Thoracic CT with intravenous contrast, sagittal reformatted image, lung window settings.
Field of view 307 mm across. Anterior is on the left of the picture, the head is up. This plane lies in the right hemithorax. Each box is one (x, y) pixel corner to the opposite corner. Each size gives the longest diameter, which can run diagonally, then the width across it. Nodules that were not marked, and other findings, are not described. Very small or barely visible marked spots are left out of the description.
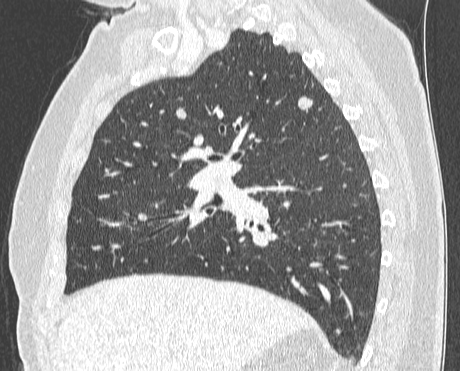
- Findings: This plane shows at least three nodules. (1) 5 mm lung nodule in the right lung, anteriorly, within (139, 214) to (146, 219). (2) Lung nodule, 9 by 7 mm, in the right upper zone, within (176, 108) to (186, 119). (3) Solid lung nodule, 11 by 10 mm, in the right upper zone, posterior, within (298, 96) to (312, 110).
- Impression: Multiple pulmonary nodules, up to 11 mm here.